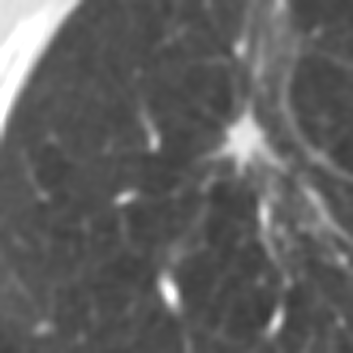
CT of the chest, targeted axial image, lung window settings.
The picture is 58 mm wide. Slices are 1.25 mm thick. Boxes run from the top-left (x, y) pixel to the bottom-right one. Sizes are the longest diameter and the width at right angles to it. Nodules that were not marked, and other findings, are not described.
Findings: There is a solid nodule in the lung, measuring about 1.0 x 0.6 cm. It lies within (228, 109) to (266, 167).